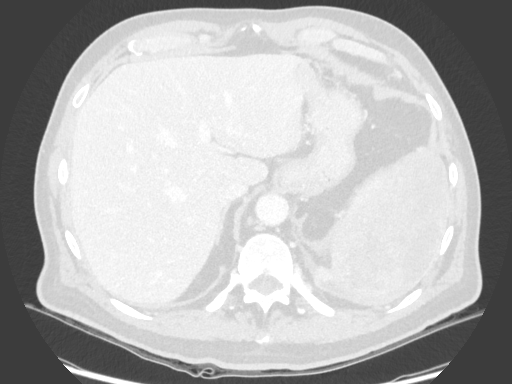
Thoracic CT with intravenous contrast, axial slice, lung window.
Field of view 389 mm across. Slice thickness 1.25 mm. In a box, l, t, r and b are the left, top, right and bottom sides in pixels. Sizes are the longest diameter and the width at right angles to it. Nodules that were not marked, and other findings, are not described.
- Findings: A solid mass is seen in the left lung, abutting the pleura; it measures about 12.9 x 8.3 cm on this slice.
- Position: It lies within l=320, t=151, r=448, b=305.